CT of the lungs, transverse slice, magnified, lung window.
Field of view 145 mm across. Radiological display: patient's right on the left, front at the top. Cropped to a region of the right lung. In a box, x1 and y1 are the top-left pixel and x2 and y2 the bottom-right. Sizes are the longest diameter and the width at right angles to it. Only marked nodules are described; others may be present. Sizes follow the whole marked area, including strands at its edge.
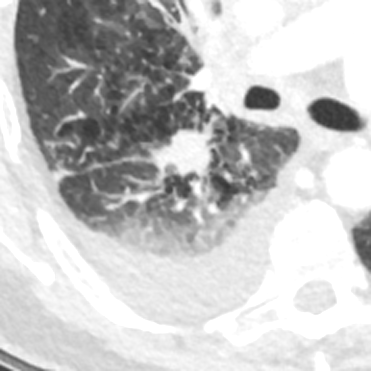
A solid lesion is seen in the right lung; it measures about 28 x 23 mm on this slice. It lies within x1=150 y1=126 x2=212 y2=178.